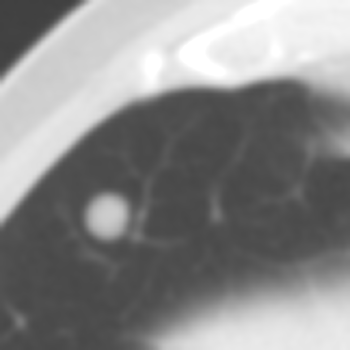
CT of the lungs, transverse slice, magnified, lung window settings.
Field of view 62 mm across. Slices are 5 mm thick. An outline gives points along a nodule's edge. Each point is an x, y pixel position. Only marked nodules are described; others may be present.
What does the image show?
Rounded nodule in the lung, close to the pleura, about 10 x 9 mm.
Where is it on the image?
Outline: 113,190 96,195 82,215 87,231 98,241 123,236 129,224 128,200.